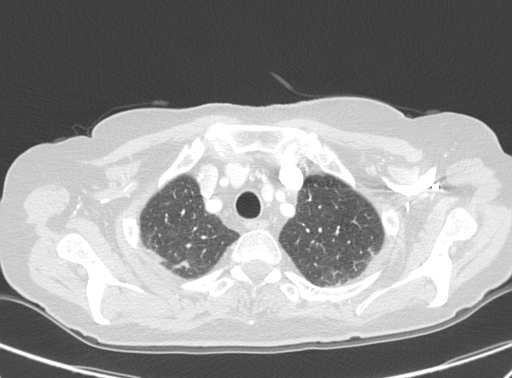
Chest CT, six axial slices from top to bottom, lung window.
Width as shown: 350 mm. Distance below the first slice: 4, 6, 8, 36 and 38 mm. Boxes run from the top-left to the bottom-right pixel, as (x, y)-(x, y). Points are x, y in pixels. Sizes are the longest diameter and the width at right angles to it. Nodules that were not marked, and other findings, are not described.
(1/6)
Cluster of touching nodules or irregular nodule in the right upper lung, posterior, about 12 x 6 mm. It lies within (173, 260)-(190, 268).
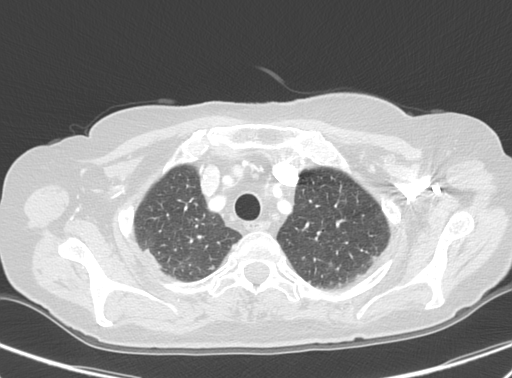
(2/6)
Nodule in the upper zone of the right lung, posteriorly, abutting the mediastinal or hilar structures, about 5 mm. Position: (208, 265)-(214, 270).
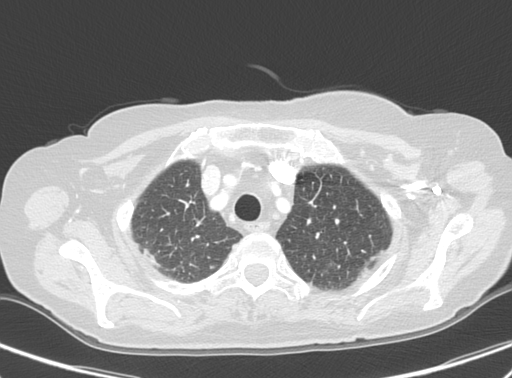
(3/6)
There is a nodule in the upper zone of the right lung, posterior, measuring about 4 mm. Position: (211, 266).
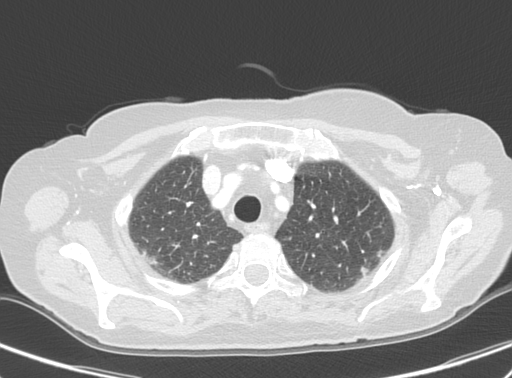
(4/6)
There is a nodule in the left upper lung, posteriorly, abutting the pleura, measuring about 7 mm. Its bounding box is (360, 267)-(369, 276).
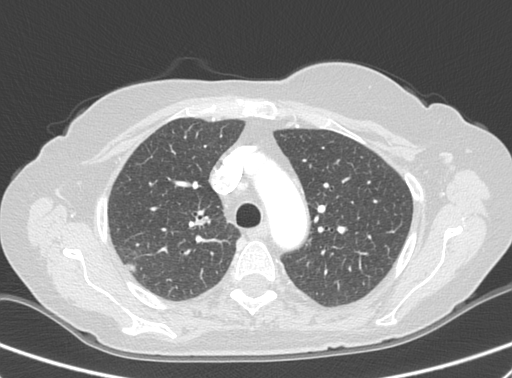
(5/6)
This slice shows two pulmonary nodules. (1) Nodule, 9 x 5 mm, in the right upper zone, posteriorly, in contact with the chest wall pleura, within (124, 265)-(135, 271). (2) Nodule, 7 x 4 mm, in the right upper zone, surrounded by aerated lung, within (196, 219)-(206, 224).
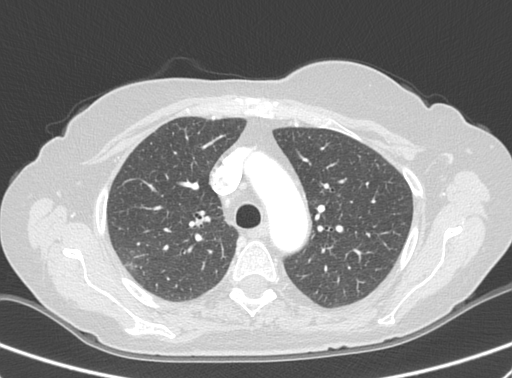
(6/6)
Nodule in the upper zone of the right lung, away from the chest wall, about 6 x 4 mm. Position: (197, 218)-(203, 226).
IMPRESSION: These slices show multiple nodules in both lungs.